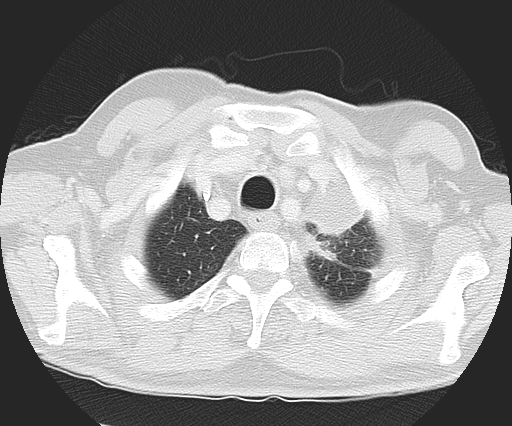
Thoracic CT with intravenous contrast, whole-chest slice followed by magnified views.
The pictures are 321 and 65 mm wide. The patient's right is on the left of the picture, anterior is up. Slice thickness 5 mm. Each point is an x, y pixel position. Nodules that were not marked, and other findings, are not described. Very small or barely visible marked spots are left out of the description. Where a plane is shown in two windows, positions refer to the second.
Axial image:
This slice shows two pulmonary lesions. (1) Solid nodule, 18 x 6 mm, in the apical zone of the left lung, against the mediastinum or hilum, at (312, 243). (2) 35 x 34 mm solid mass in the left upper lung, anterior, at (335, 212).
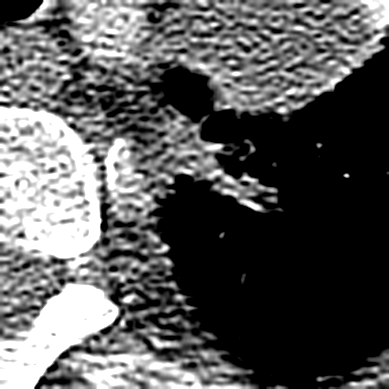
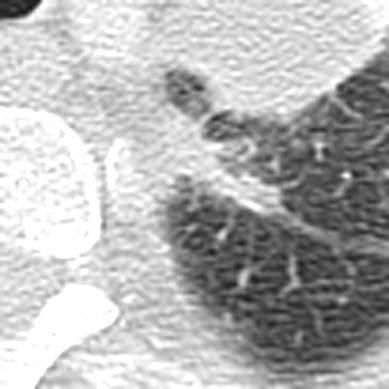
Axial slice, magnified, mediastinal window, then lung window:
There is a solid nodule in the lung, against the mediastinum or hilum, measuring about 18 x 6 mm.
Summary: These slices show two lesions in the left lung.